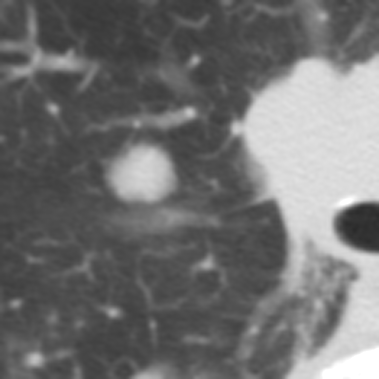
CT of the chest, enlarged axial slice, lung window.
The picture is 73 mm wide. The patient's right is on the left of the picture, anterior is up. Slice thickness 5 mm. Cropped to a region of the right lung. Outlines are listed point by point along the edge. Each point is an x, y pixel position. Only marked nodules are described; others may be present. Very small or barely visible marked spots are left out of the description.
A solid nodule is seen in the right lung, away from the chest wall; it measures about 14 by 12 mm on this slice. Its edge follows (105, 162) (107, 186) (119, 201) (155, 204) (175, 184) (172, 162) (157, 145) (140, 145).